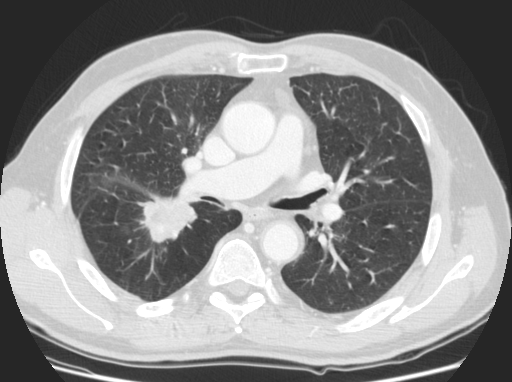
CT of the lungs with intravenous contrast, axial slice, lung window settings.
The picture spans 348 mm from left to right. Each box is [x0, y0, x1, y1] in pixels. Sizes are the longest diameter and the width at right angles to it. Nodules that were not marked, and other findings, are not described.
FINDINGS: There is a solid lung mass in the right lung, measuring about 3.6 x 3.1 cm. It is of uniform soft-tissue density and hides the vessels within it. Location on the image: [143, 197, 195, 242].
Impression: Solid lung mass in the right lung, 3.6 cm.